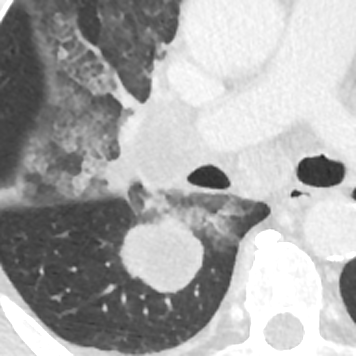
Chest CT, targeted transverse slice, lung window settings.
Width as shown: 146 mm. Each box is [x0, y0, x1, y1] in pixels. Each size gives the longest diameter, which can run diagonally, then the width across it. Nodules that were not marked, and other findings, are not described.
This slice shows a solid mass of about 33 by 30 mm in the lung. It lies within [124, 217, 203, 290].